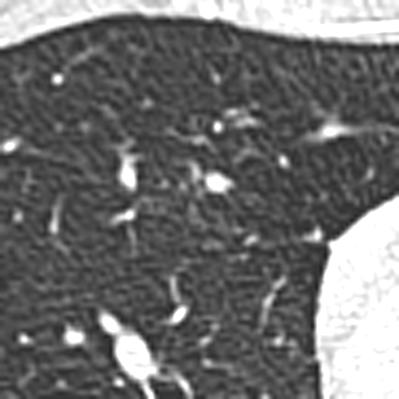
CT of the chest, series of three enlarged axial images, cranial to caudal, lung window settings.
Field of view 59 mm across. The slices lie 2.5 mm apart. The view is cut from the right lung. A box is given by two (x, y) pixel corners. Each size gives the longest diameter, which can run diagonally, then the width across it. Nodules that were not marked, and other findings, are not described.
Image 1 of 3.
This slice shows a solid pulmonary nodule of about 0.4 x 0.4 cm in the right lung. This slice passes near its upper edge. Location on the image: (210, 175)-(231, 196).
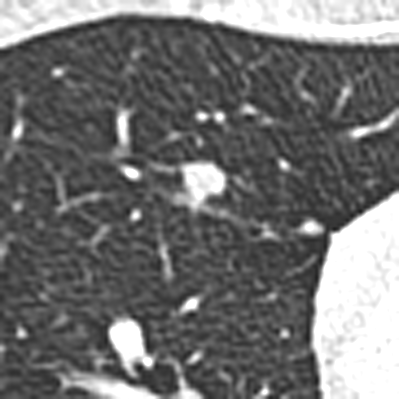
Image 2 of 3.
Solid pulmonary nodule in the right lung, surrounded by aerated lung, about 0.7 x 0.6 cm. It is dense throughout, with no ground-glass part. Location on the image: (184, 167)-(227, 205).
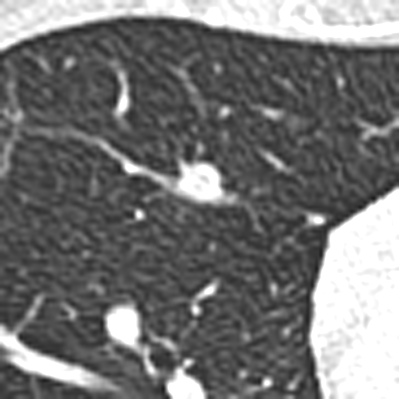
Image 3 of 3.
Solid pulmonary nodule in the right lung, surrounded by aerated lung, about 0.7 x 0.6 cm. It lies within (180, 167)-(223, 205).
Impression: Solid pulmonary nodule in the right lung, up to 0.7 cm on these images.